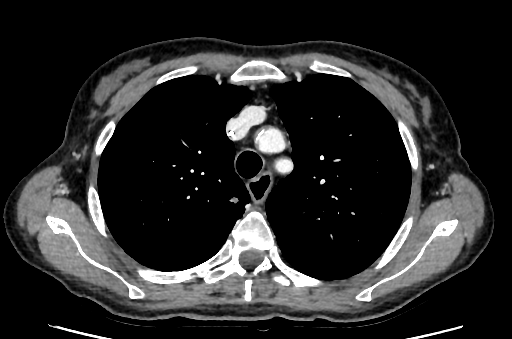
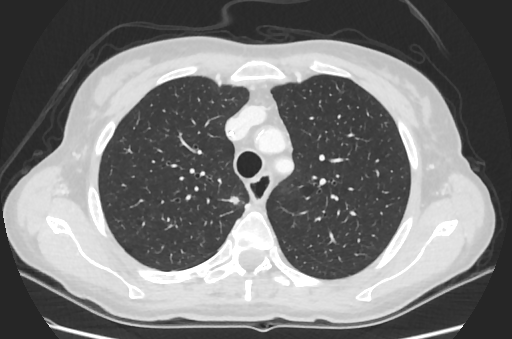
Chest CT with intravenous contrast, transverse slice, mediastinal window, then lung window.
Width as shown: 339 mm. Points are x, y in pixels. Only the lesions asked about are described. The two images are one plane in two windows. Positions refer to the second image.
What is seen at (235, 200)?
Solid nodule in the right upper lobe, about 7 mm. It is dense throughout, with no ground-glass part.